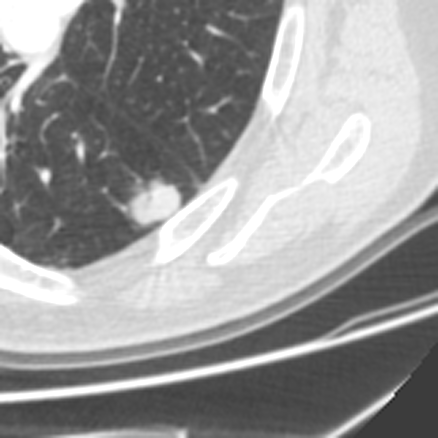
CT of the lungs, seven magnified axial slices from top to bottom, lung window.
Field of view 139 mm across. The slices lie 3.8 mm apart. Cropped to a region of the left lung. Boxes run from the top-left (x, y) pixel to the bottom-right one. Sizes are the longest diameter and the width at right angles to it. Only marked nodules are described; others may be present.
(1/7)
Solid mass in the left lung, about 1.6 x 1.1 cm. It is larger on the slices below. It lies within (133, 188) to (181, 225).
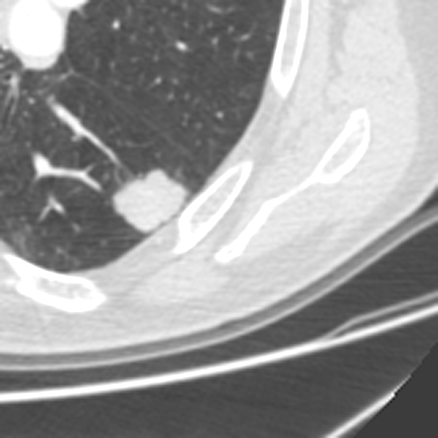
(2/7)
At this level it is about 2.4 x 1.9 cm. Its bounding box is (114, 171) to (187, 233).
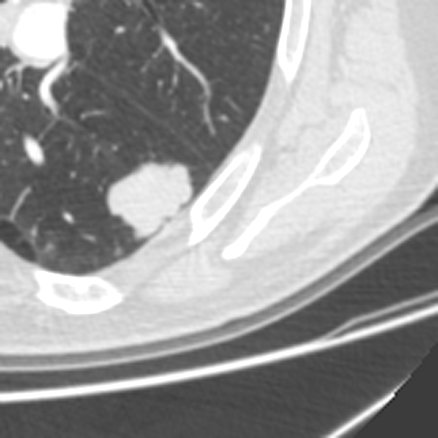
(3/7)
At this level it is about 2.7 x 2.0 cm. It is dense throughout, with no ground-glass part. Location on the image: (109, 166) to (192, 236).
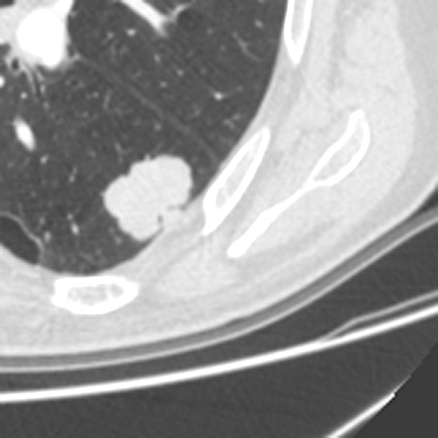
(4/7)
It measures about 2.9 x 2.4 cm on this slice. Its bounding box is (106, 158) to (192, 241).
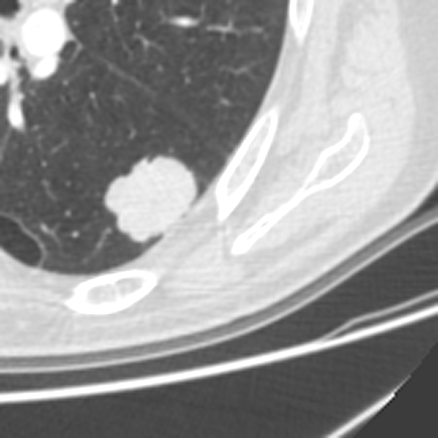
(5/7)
It measures about 3.0 x 2.6 cm on this slice. Location on the image: (106, 158) to (198, 243).
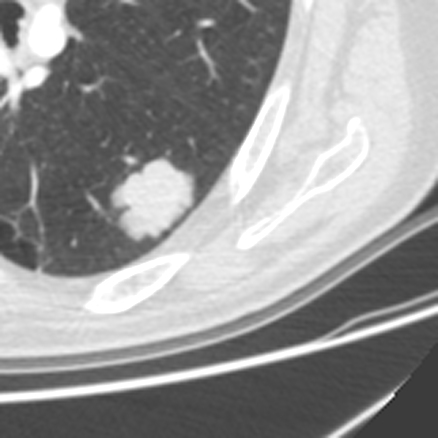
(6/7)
It measures about 2.6 x 2.3 cm on this slice. Location on the image: (120, 161) to (192, 238).
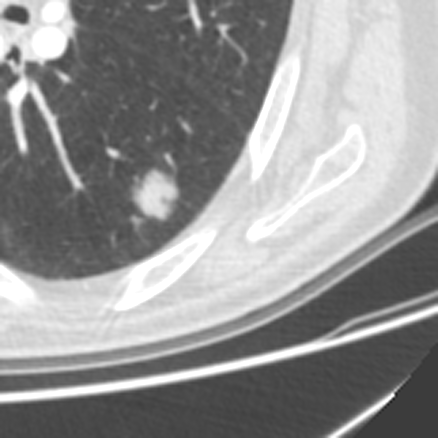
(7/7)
About 1.6 x 1.4 cm here. It is larger on the slices above. Location on the image: (136, 171) to (181, 219).
Summary: Solid mass in the left lung. It has a volume of about 9.2 mL and a craniocaudal extent of 28 mm.